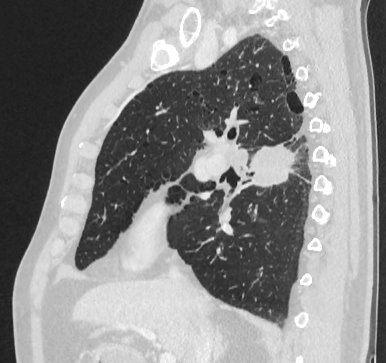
Chest CT, sagittal reformatted image, lung window settings.
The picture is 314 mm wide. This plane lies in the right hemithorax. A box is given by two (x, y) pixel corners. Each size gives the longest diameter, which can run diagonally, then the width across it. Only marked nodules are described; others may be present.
On this image: This plane shows a solid mass of about 44 x 34 mm in the right mid lung, posterior. It is of uniform soft-tissue density and hides the vessels within it. Location on the image: (247, 143)-(296, 187).
IMPRESSION: 44 mm solid mass in the right mid zone.